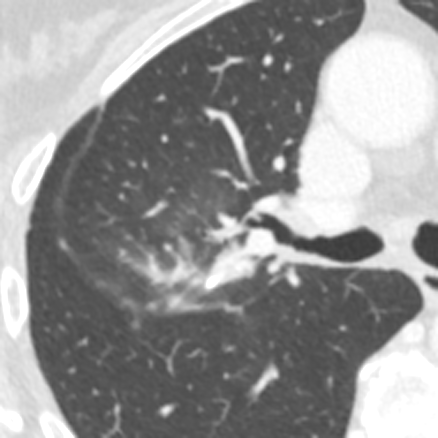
Thoracic CT, five magnified axial slices from top to bottom, lung window (level -600, width 1600 HU).
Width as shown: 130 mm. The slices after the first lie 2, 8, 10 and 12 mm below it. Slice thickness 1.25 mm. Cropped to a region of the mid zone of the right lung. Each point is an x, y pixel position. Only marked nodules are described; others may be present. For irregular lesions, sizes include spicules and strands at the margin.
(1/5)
There are two pulmonary nodules on this slice. (1) Solid pulmonary nodule, 24 by 15 mm, in the right mid zone, at (177, 301). (2) Solid pulmonary nodule, 17 by 16 mm, in the right mid zone, at (232, 264).
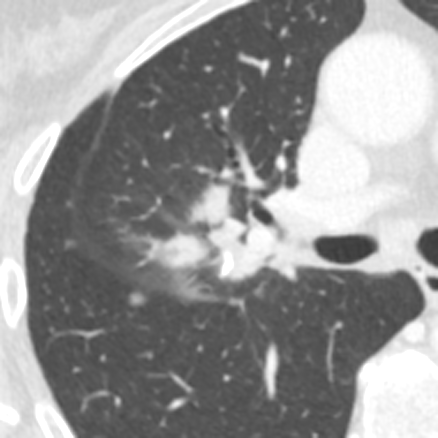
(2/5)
There are two pulmonary lesions on this slice. (1) 6 by 4 mm pulmonary nodule in the right lung, away from the chest wall, at (136, 299). (2) 35 by 28 mm solid mass in the right mid zone, against the mediastinum or hilum, at (213, 207).
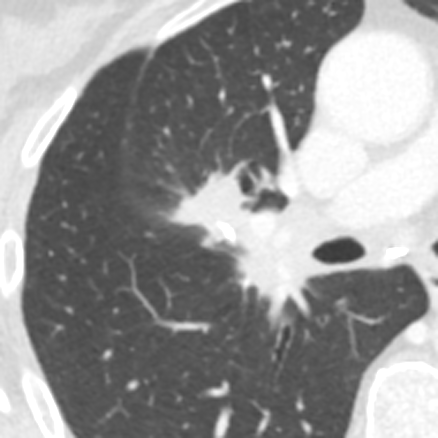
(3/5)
This slice shows an irregular solid mass of about 48 by 25 mm in the right mid zone, abutting the mediastinal or hilar structures. It is of uniform soft-tissue density and hides the vessels within it.
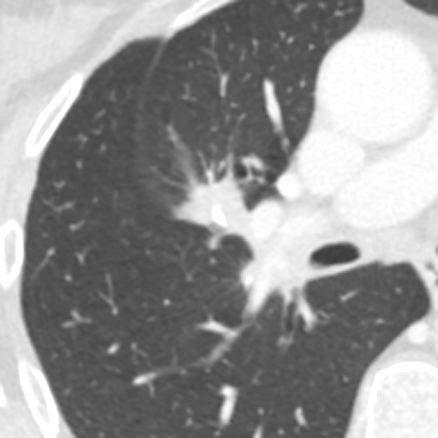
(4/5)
This slice shows a solid mass of about 31 by 24 mm in the mid zone of the right lung.
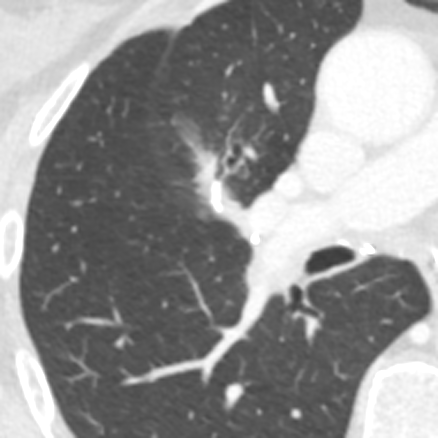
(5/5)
Two nodules are seen on this slice. (1) 15 by 8 mm solid pulmonary nodule in the right mid zone, at (204, 176). (2) 18 by 8 mm solid pulmonary nodule in the right mid zone, at (231, 210).
Conclusion: These slices show multiple lesions in the right lung.